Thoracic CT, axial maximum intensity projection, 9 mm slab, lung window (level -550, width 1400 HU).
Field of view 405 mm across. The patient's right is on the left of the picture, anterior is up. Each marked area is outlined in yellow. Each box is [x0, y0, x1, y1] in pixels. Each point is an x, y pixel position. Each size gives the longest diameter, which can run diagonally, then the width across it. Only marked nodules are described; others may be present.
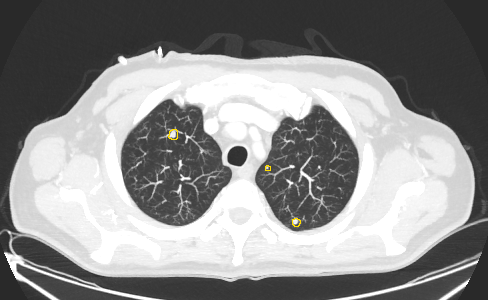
On this image: Three nodules are seen on this projection. (1) 7 mm solid nodule in the right upper lobe, within [169, 130, 176, 138]. (2) Nodule, 3 mm, in the upper zone of the left lung, at (267, 168). (3) Nodule, 6 mm, in the upper zone of the left lung, posterior, within [293, 219, 299, 225].
IMPRESSION: Multiple pulmonary nodules in both lungs, up to 7 mm here.